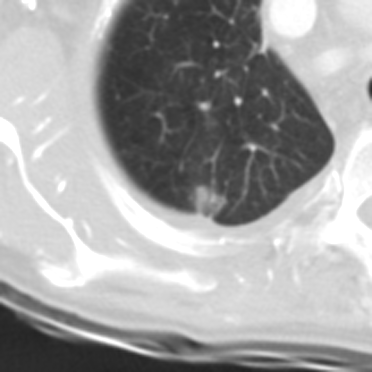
Thoracic CT, five magnified axial slices from top to bottom, lung window settings.
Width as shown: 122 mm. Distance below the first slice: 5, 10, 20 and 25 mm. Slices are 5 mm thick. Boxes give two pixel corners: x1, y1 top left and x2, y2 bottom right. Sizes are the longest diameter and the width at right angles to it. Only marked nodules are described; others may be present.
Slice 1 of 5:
A solid mass is seen in the lung; it measures about 1.4 x 1.0 cm on this slice. Position: x1=188 y1=186 x2=230 y2=219.
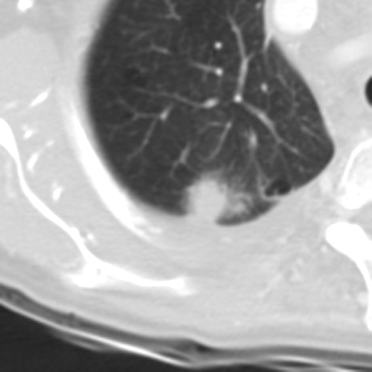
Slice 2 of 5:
Solid mass in the lung, about 2.4 x 1.7 cm. Location on the image: x1=178 y1=172 x2=250 y2=224.
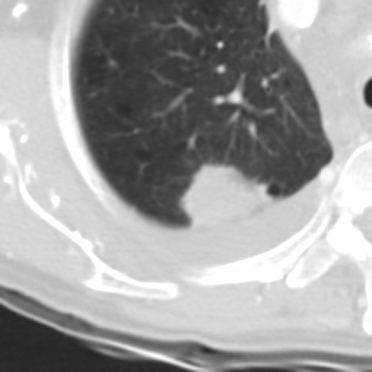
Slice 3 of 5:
Solid mass in the lung, about 3.1 x 2.1 cm. It is of uniform soft-tissue density and hides the vessels within it. Location on the image: x1=182 y1=163 x2=276 y2=228.
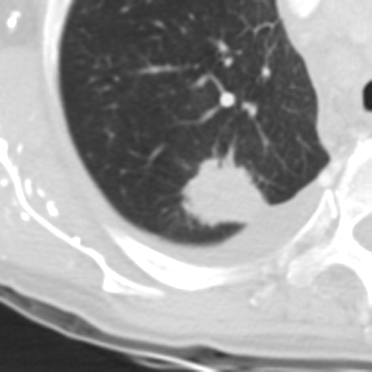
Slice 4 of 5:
This slice shows a solid mass of about 2.9 x 2.4 cm in the lung. Location on the image: x1=181 y1=157 x2=269 y2=226.
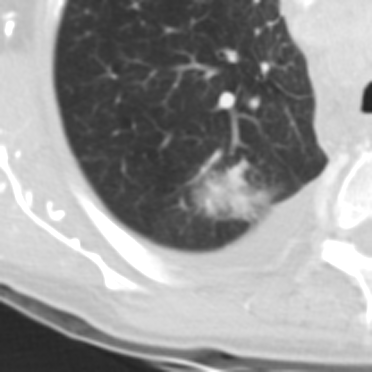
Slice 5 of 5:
There is a solid mass in the lung, measuring about 3.1 x 2.2 cm. Its bounding box is x1=188 y1=159 x2=282 y2=224.
Summary: Solid mass in the lung, up to 3.1 cm on these images.